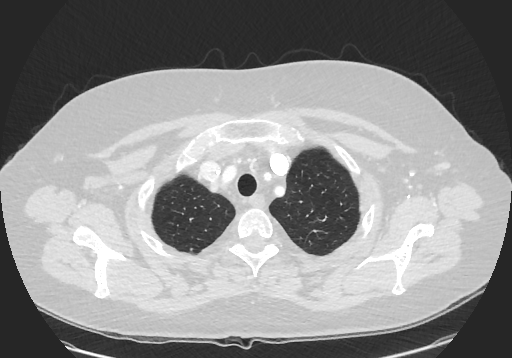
Chest CT, contrast-enhanced, series of five axial images, cranial to caudal, lung window (level -500, width 1500 HU).
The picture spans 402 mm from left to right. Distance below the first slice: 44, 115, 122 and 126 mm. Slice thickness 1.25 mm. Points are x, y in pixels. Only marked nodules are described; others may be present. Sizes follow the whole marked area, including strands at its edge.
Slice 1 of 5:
There is a lung nodule in the right upper zone, posterior, in contact with the chest wall pleura, measuring about 0.3 x 0.3 cm. It lies at (191, 249).
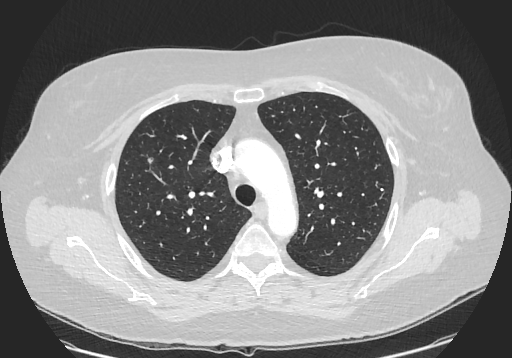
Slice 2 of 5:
Solid lung nodule in the right upper lobe, about 0.5 x 0.4 cm. Location on the image: (150, 160).
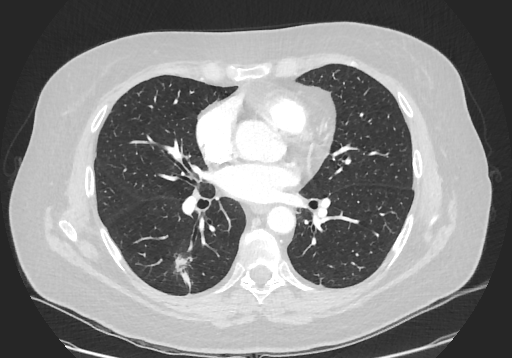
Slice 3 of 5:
There is a cluster of touching nodules or irregular nodule in the right lung, posteriorly, measuring about 2.6 x 1.0 cm. Location on the image: (181, 264).
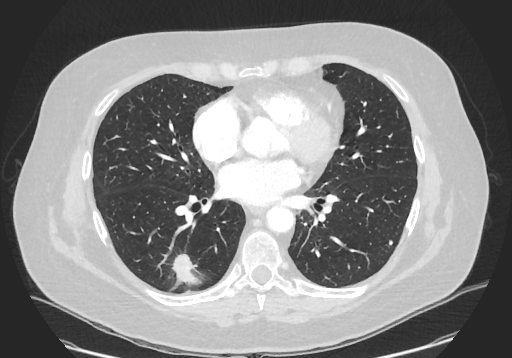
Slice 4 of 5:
There is a solid lung nodule in the right lung, posteriorly, close to the pleura, measuring about 2.6 x 1.7 cm. It is dense throughout, with no ground-glass part. It lies about 6 mm from the chest wall pleura. It lies at (182, 265).
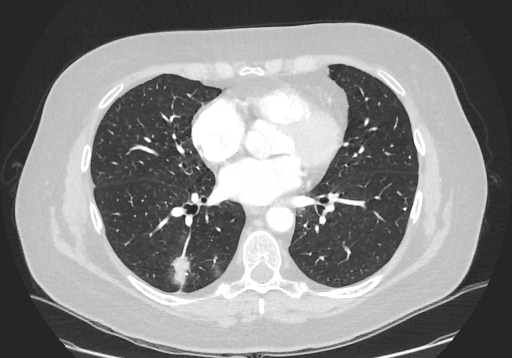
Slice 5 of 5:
This slice shows an irregular nodule or cluster of touching nodules of about 2.3 x 1.3 cm in the right lung, posterior. Position: (180, 265).
Impression: Multiple pulmonary nodules in the right lung.